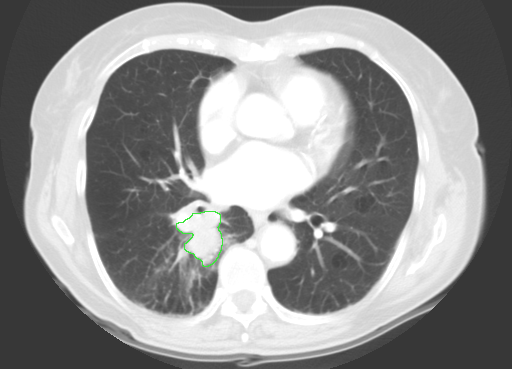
CT of the chest, contrast-enhanced, axial slice through the mid lungs, lung window settings.
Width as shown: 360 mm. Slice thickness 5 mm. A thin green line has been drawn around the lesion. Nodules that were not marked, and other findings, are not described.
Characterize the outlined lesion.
Solid mass in the right mid zone, about 38 by 33 mm.